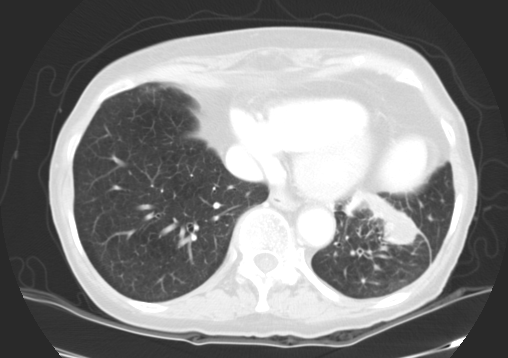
Thoracic CT, contrast-enhanced, series of four axial images, cranial to caudal, lung window (level -550, width 1400 HU).
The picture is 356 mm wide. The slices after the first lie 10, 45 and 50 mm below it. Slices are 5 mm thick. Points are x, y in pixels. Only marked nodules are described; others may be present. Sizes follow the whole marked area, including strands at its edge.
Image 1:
Solid mass in the left lower lobe, about 56 x 29 mm. It lies at (399, 230).
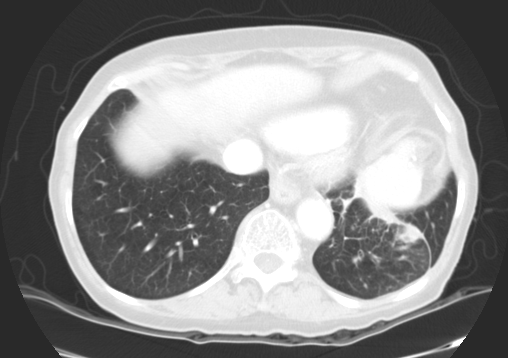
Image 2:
There is an elongated, band-like lesion in the left lower lobe, measuring about 45 x 15 mm. Location on the image: (410, 235).
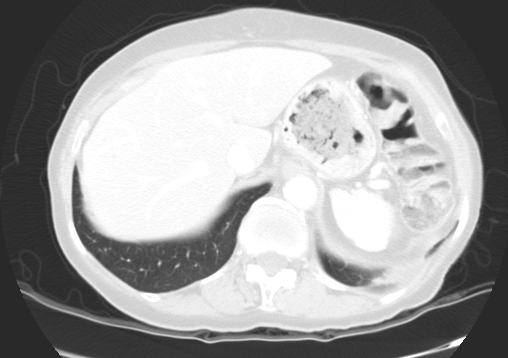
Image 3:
No nodule is recorded at this level.
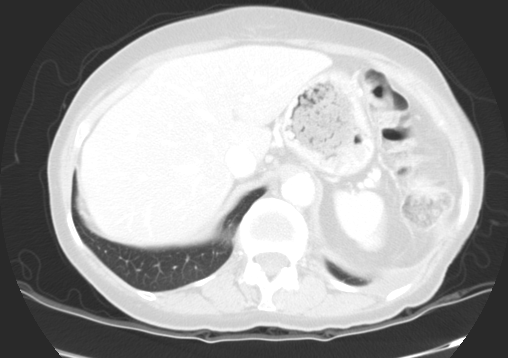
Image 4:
No marked nodule on this slice.
IMPRESSION: Solid mass in the left lower lobe, up to 56 mm on these images.